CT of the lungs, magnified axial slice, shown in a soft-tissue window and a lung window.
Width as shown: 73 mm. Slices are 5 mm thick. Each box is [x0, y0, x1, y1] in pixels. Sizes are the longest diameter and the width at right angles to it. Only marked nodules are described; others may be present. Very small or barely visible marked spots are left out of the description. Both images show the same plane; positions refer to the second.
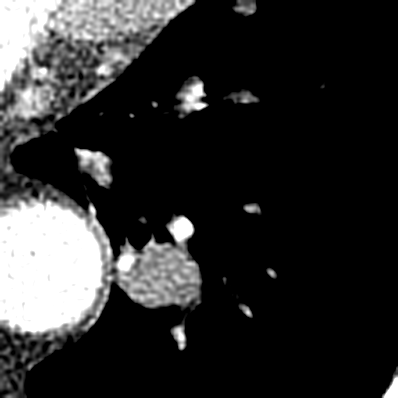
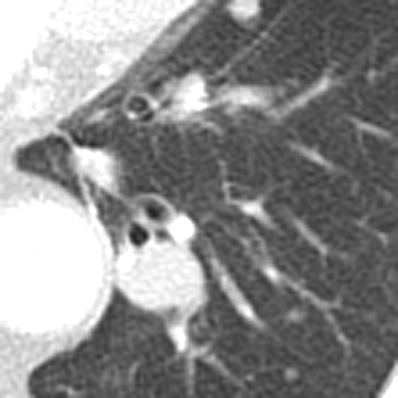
- Findings: This slice shows at least two nodules. (1) 17 by 14 mm solid nodule, within [122, 237, 211, 318]. (2) 3 mm nodule, within [287, 370, 300, 383].
- Impression: Multiple pulmonary nodules, up to 17 mm here.